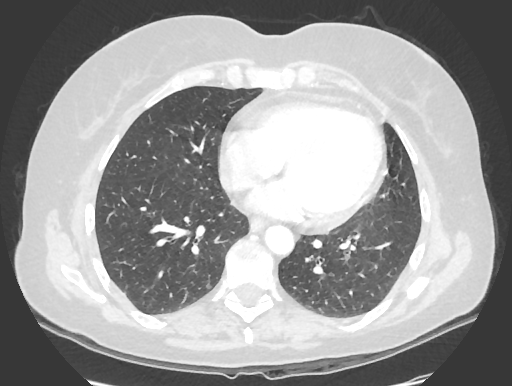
CT of the lungs, contrast-enhanced, axial slice through the lower lungs, lung window settings.
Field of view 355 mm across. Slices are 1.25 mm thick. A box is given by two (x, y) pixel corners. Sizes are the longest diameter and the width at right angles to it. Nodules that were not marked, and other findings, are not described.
FINDINGS: This slice shows a nodule of about 0.4 x 0.4 cm in the right lower lobe, posterior. Its bounding box is (206, 284)-(212, 289).